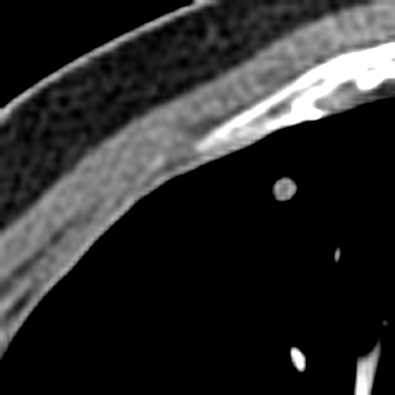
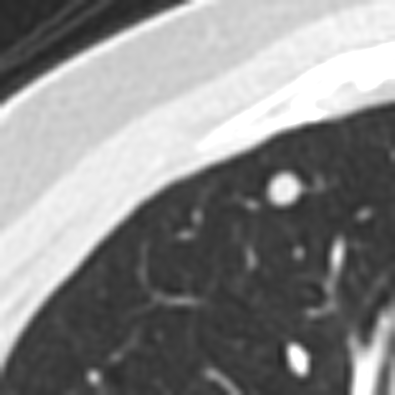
CT of the lungs, enlarged axial slice, shown in a soft-tissue window and a lung window.
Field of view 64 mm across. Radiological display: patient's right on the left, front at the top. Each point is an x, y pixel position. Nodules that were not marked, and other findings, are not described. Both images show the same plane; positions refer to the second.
{"findings": "Nodule in the lung, peripheral, about 8 by 6 mm.", "position": "(287, 190).", "impression": "Nodule in the lung, 7 mm in average diameter."}